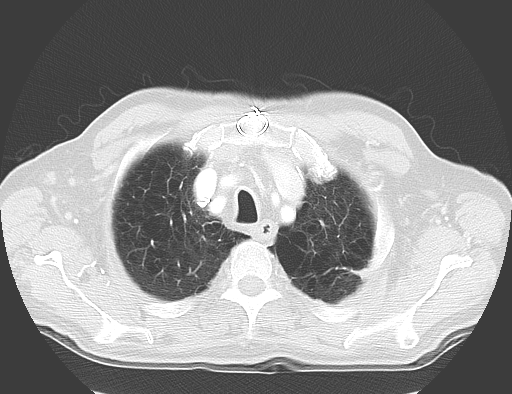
Thoracic CT, contrast-enhanced, axial image, lung window settings.
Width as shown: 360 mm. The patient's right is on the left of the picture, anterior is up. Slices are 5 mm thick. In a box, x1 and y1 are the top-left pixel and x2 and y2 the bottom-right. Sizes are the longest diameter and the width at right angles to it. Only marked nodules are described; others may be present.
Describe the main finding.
There is a solid nodule in the upper zone of the left lung, posterior, measuring about 9 x 5 mm.
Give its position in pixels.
Its bounding box is x1=359 y1=269 x2=367 y2=280.